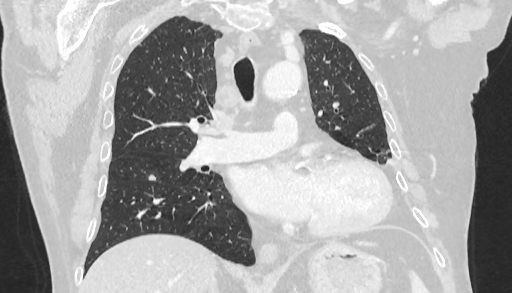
CT of the lungs with intravenous contrast, coronal reformat, lung window.
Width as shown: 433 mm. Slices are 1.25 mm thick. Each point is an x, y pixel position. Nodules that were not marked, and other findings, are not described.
FINDINGS: This plane shows a solid nodule of about 0.6 x 0.5 cm in the right lung. It lies at (152, 177).
Conclusion: 0.6 cm solid nodule in the right lung.